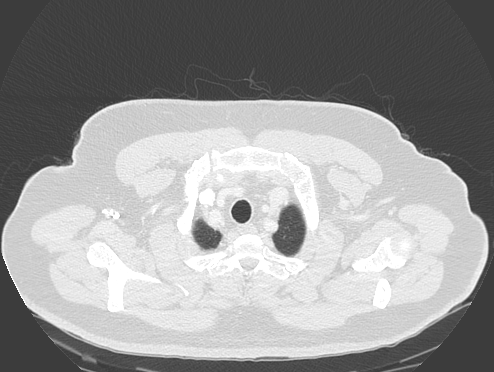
Chest CT with intravenous contrast, series of six axial images, cranial to caudal, lung window.
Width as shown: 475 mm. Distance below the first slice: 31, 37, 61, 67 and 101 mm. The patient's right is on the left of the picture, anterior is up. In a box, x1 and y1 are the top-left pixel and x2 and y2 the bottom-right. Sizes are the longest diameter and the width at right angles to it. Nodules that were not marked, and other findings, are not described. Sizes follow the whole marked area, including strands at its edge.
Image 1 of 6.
No nodule is recorded at this level.
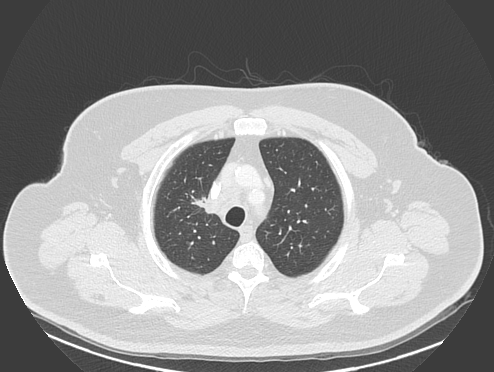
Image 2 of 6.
There is a solid lesion in the right upper lobe, measuring about 41 by 25 mm. It lies within x1=202 y1=188 x2=241 y2=219.
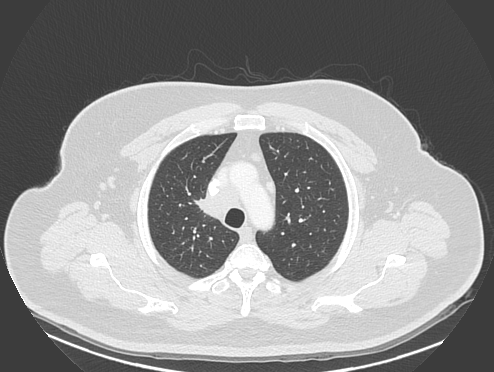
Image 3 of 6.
There is a solid lesion in the right upper lobe, against the mediastinum or hilum, measuring about 43 by 40 mm. Its bounding box is x1=196 y1=181 x2=240 y2=222.
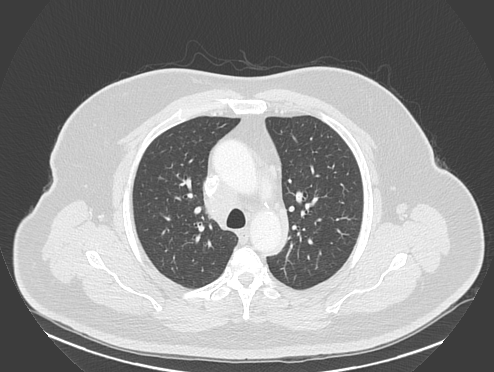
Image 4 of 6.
Solid lesion in the right upper lobe, abutting the mediastinal or hilar structures, about 46 by 33 mm. Location on the image: x1=206 y1=182 x2=240 y2=229.
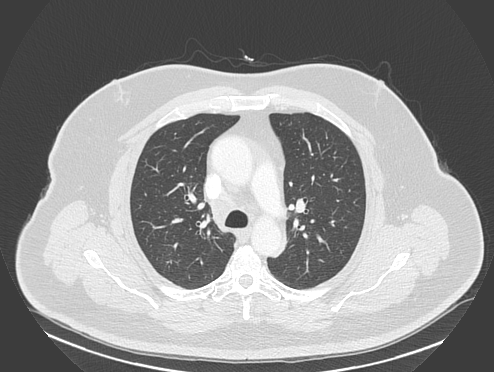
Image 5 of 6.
A solid lesion is seen in the right upper lobe; it measures about 40 by 25 mm on this slice. Its bounding box is x1=210 y1=189 x2=236 y2=230.
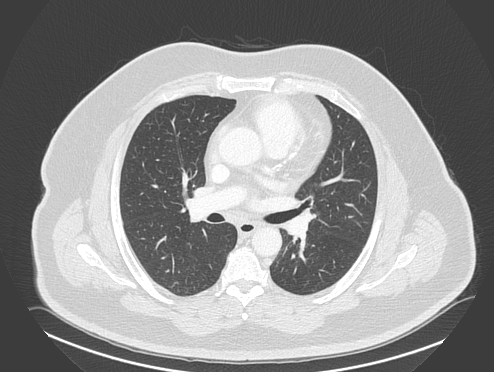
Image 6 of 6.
No nodule is marked on this slice.
IMPRESSION: Solid lesion in the right upper lobe, up to 46 mm on these images.